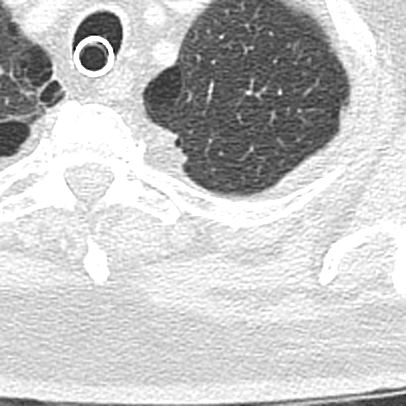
CT of the chest, targeted axial image, lung window (level -600, width 1500 HU).
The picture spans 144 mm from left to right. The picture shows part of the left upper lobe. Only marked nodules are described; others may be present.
FINDINGS: A solid nodule is seen in the left upper lobe; it measures about 1.9 x 0.7 cm on this slice.